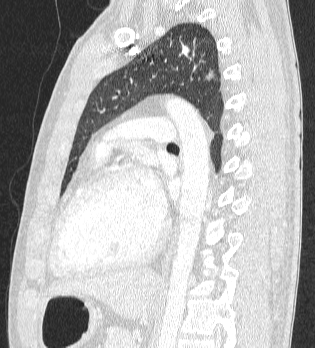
Chest CT, contrast-enhanced, sagittal reformat, lung window.
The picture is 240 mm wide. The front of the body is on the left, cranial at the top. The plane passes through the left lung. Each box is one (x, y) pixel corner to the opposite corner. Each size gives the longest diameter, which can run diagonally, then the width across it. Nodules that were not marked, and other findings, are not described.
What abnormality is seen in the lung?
This plane shows a subsolid nodule of about 7 mm in the left upper zone, posteriorly.
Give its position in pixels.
It lies within (206, 71) to (213, 78).